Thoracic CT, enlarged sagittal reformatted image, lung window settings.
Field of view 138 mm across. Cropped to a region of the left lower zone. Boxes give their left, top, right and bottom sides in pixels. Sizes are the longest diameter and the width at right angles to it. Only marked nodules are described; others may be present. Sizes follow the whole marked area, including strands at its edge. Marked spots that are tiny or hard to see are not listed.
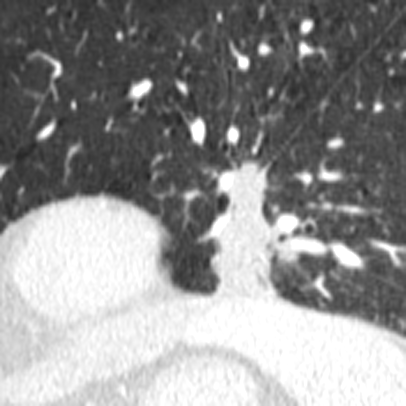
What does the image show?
A solid mass is seen in the lower zone of the left lung; it measures about 3.2 x 2.2 cm on this plane.
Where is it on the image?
Location on the image: left=214, top=221, right=306, bottom=281.